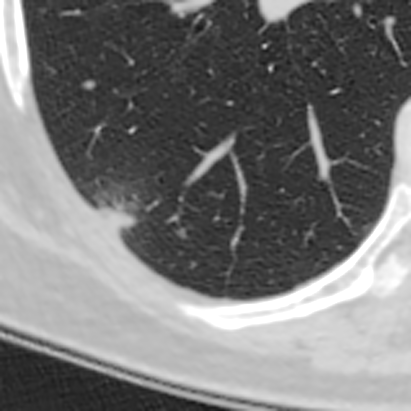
CT of the lungs, series of seven enlarged axial images, cranial to caudal, lung window.
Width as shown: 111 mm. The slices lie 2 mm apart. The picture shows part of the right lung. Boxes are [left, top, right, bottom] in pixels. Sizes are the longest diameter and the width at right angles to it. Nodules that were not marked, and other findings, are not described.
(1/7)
A solid lung nodule is seen in the right lung; it measures about 12 x 8 mm on this slice. It is larger on the slices below. Location on the image: [97, 204, 139, 229].
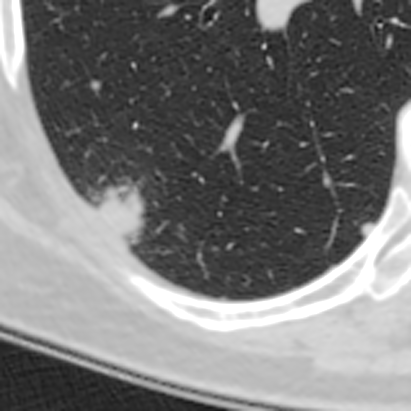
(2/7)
Two nodules are seen on this slice. (1) 19 x 13 mm solid lung nodule in the right lung, within [90, 186, 146, 250]. (2) 5 x 3 mm lung nodule in the right lung, within [362, 222, 375, 237].
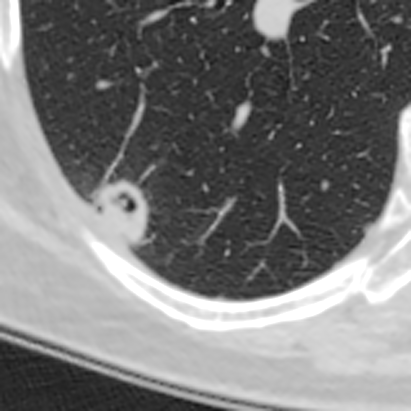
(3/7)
There is a solid lung nodule in the right lung, against the costal pleura, measuring about 20 x 13 mm. It lies within [88, 181, 149, 247].
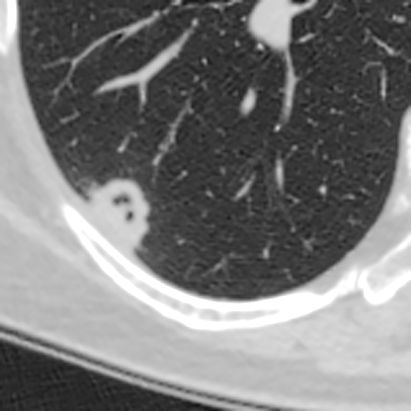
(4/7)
There is a solid lung nodule in the right lung, against the costal pleura, measuring about 22 x 14 mm. It is dense throughout, with no ground-glass part. Location on the image: [85, 181, 149, 250].
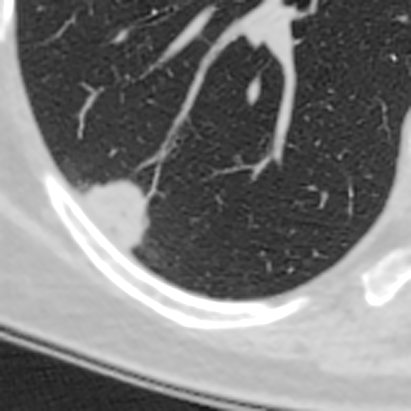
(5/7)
This slice shows a solid lung nodule of about 21 x 15 mm in the right lung, abutting the pleura. Its bounding box is [85, 181, 149, 250].
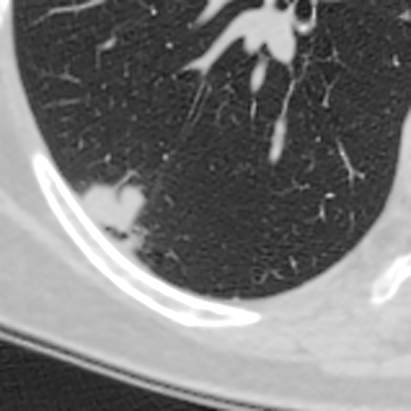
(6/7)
There is a solid lung nodule in the right lung, abutting the pleura, measuring about 23 x 16 mm. It lies within [80, 181, 149, 250].
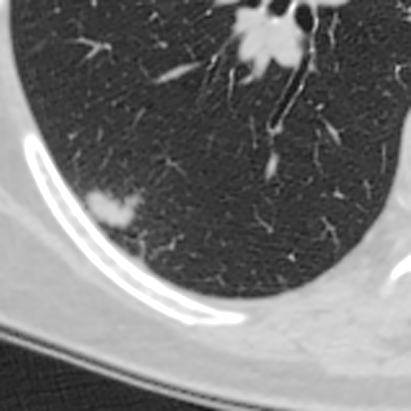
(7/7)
This slice shows a solid lung nodule of about 17 x 12 mm in the right lung. It lies within [83, 191, 144, 232].
IMPRESSION: Two nodules are seen on these slices in the right lung.